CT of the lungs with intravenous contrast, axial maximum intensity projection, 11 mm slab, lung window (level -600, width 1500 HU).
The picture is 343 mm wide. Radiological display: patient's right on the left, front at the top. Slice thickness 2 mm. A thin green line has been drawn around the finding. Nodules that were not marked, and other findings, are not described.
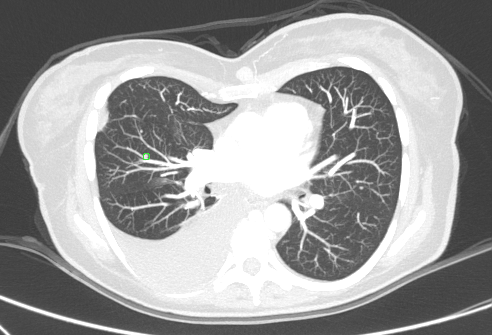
{"findings": "Nodule in the right lung, about 0.4 x 0.4 cm.", "impression": "0.4 cm nodule in the right lung."}